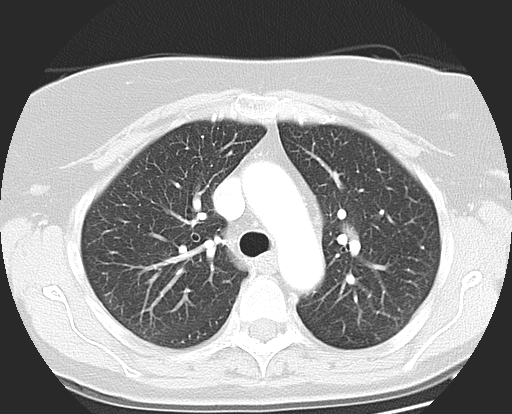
Chest CT, contrast-enhanced, four axial slices from top to bottom, lung window settings.
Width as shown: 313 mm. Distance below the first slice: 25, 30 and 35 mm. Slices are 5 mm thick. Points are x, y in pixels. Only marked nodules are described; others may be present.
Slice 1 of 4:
No marked nodule on this slice.
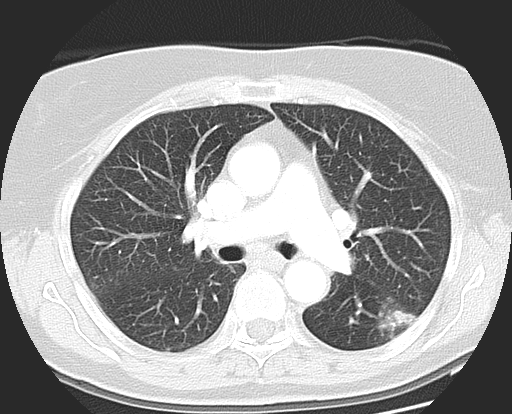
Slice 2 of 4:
A solid mass is seen in the left mid zone, posteriorly; it measures about 2.6 x 2.3 cm on this slice. Location on the image: (393, 318).
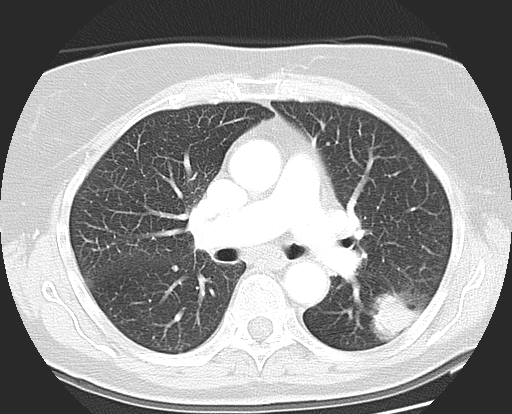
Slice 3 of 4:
The mass measures about 3.0 x 2.7 cm here. It lies at (390, 314).
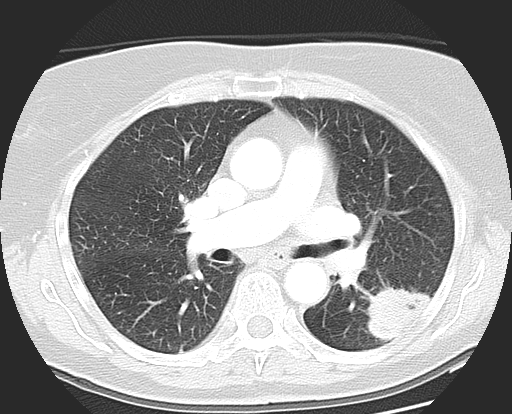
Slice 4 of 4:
The mass measures about 4.2 x 2.8 cm here. It is dense throughout, with no ground-glass part. Location on the image: (390, 312).
Impression: Solid mass in the left mid zone, up to 4.2 cm on these images.